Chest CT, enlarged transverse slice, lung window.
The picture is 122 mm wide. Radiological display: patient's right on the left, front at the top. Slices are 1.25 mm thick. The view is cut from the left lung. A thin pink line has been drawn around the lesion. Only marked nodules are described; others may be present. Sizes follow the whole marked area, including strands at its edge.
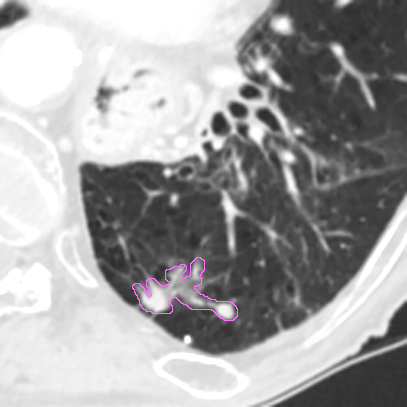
On this image: Irregular mass or group of merging nodules in the left lung, about 32 by 19 mm.